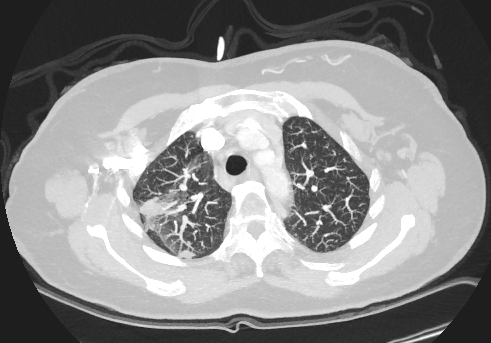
CT of the chest with intravenous contrast, 9 mm axial MIP, lung window.
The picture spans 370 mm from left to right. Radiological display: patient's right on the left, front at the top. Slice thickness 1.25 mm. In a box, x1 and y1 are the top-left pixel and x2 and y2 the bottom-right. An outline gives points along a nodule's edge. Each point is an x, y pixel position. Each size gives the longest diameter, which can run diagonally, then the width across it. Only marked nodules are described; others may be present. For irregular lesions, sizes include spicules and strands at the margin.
On this image: At least two lesions are seen on this projection. (1) Group of merging nodules or irregular mass, 3.6 x 2.7 cm, in the right upper zone, outline 176,203 161,202 162,196 137,205 132,214 133,217 141,213 145,215 145,232 149,227 155,228 158,215 177,215 177,209 169,210. (2) 1.5 x 1.2 cm cluster of touching nodules or irregular nodule in the right upper zone, posteriorly, within x1=177 y1=241 x2=196 y2=259.
Summary: Multiple pulmonary lesions in the right lung, up to 3.6 cm here.